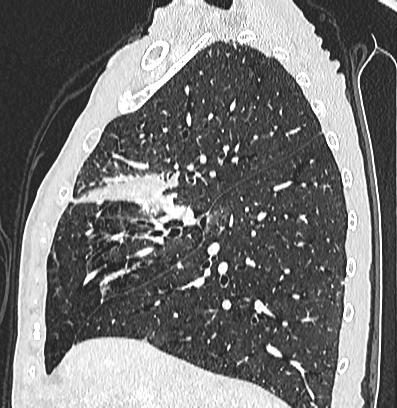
CT of the lungs with intravenous contrast, sagittal reformatted image, lung window.
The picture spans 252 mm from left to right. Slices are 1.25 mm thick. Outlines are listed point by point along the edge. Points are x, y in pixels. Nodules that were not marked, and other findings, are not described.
Elongated, band-like lesion in the lung, anterior, about 66 x 16 mm. Outline: 178,182 159,175 115,179 101,189 87,191 76,202 159,196 168,186 177,188.